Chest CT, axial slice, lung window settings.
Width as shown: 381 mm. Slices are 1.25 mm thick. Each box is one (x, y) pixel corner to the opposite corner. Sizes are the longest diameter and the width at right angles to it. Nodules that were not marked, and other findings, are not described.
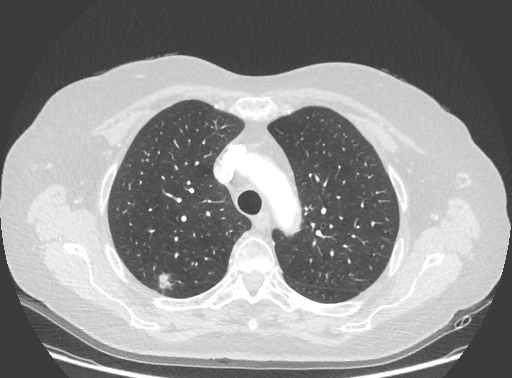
On this image: Solid nodule in the right upper lung, posterior, about 0.9 x 0.6 cm. It is larger on the slices below. Its bounding box is (160, 275) to (169, 284).